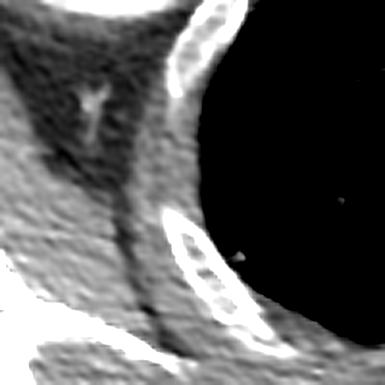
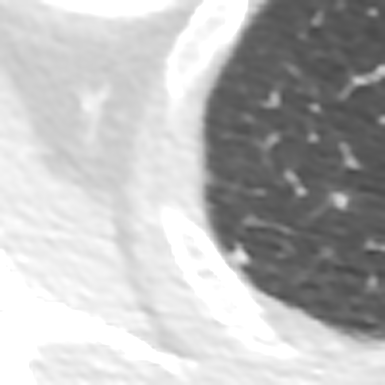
Chest CT, targeted axial image, shown in a soft-tissue window and a lung window.
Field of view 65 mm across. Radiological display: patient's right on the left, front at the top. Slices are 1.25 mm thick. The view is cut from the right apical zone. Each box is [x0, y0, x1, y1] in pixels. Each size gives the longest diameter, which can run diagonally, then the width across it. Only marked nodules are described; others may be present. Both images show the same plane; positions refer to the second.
Description: There is a lung nodule in the apical zone of the right lung, in contact with the chest wall pleura, measuring about 3 mm. Its bounding box is [235, 248, 249, 265].
Conclusion: Right apical zone: lung nodule, 3 mm in average diameter.